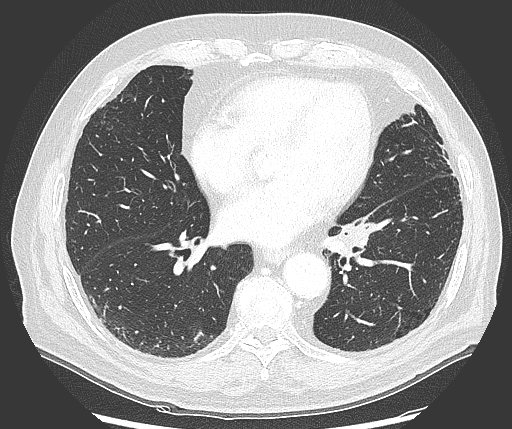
CT of the lungs, contrast-enhanced, transverse slice, lung window settings.
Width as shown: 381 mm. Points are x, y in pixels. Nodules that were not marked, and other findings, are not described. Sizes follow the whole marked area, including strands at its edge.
- Findings: Solid mass in the left lung, about 3.3 x 1.8 cm.
- Appearance: It is of uniform soft-tissue density and hides the vessels within it.
- Position: (358, 236).